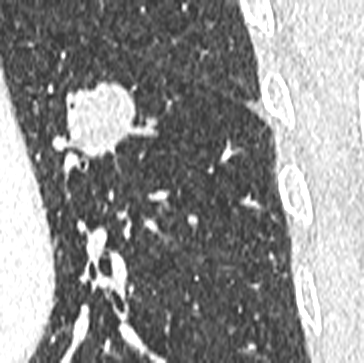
Chest CT, magnified coronal reconstruction, lung window settings.
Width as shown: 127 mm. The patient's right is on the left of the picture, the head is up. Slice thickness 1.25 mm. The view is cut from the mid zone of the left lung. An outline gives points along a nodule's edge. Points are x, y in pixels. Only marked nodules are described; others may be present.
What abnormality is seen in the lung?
Solid nodule in the mid zone of the left lung, about 26 by 24 mm.
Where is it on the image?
Its edge follows 71,97 73,110 68,114 68,126 74,142 86,146 116,146 122,142 124,136 130,135 134,111 125,86 100,83 89,93 77,93.